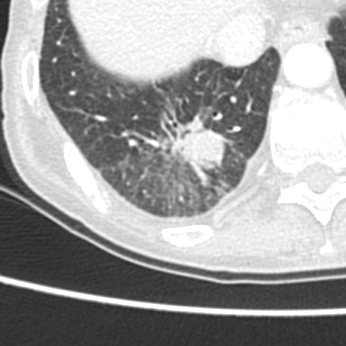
CT of the chest, eight enlarged axial slices from top to bottom, lung window.
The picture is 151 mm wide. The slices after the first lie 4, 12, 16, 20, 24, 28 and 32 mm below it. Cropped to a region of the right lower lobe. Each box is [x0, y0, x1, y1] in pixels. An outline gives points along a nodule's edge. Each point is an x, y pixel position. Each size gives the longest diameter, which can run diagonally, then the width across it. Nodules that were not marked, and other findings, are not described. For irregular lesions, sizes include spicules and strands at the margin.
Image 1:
A solid lesion is seen in the right lower lobe; it measures about 24 x 22 mm on this slice. Its bounding box is [172, 116, 224, 167].
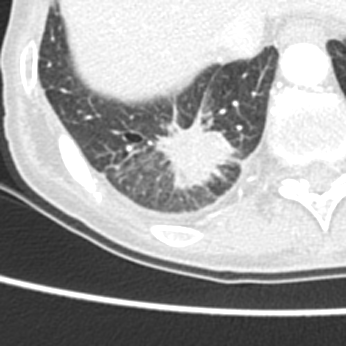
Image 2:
Solid lesion in the right lower lobe, about 34 x 34 mm. Location on the image: [157, 111, 234, 187].
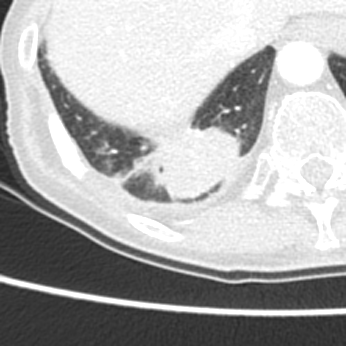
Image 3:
This slice shows a solid lesion of about 42 x 33 mm in the right lower lobe. It is of uniform soft-tissue density and hides the vessels within it. Its bounding box is [149, 123, 244, 198].
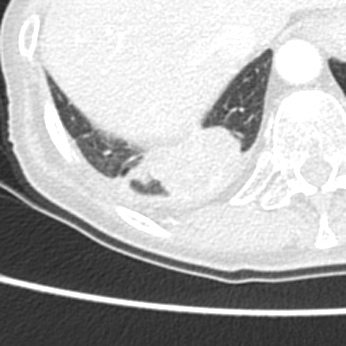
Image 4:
A solid lesion is seen in the right lower lobe; it measures about 52 x 30 mm on this slice. It lies within [125, 125, 241, 199].
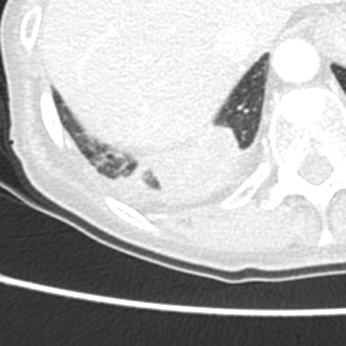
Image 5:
This slice shows a solid lesion of about 55 x 29 mm in the right lower lobe. Its bounding box is [118, 125, 240, 198].
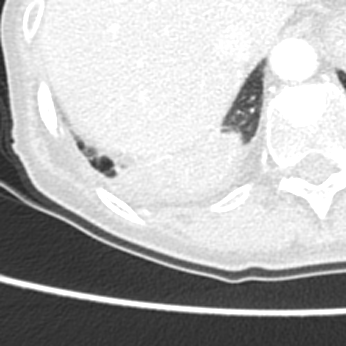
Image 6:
A solid lesion is seen in the right lower lobe; it measures about 62 x 29 mm on this slice. Position: [111, 128, 249, 204].
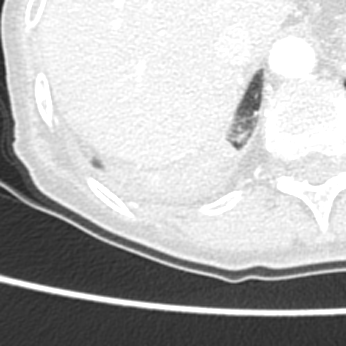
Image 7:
This slice shows a solid lesion of about 63 x 26 mm in the right lower lobe. Position: [102, 139, 243, 204].
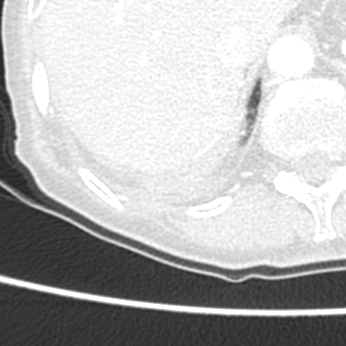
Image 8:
A solid lesion is seen in the right lower lobe; it measures about 58 x 22 mm on this slice. Its edge follows 240,126 236,134 218,153 183,171 153,175 117,172 117,175 135,184 176,195 189,195 199,192 216,183 240,152.
Conclusion: Solid lesion in the right lower lobe, up to 63 mm on these images.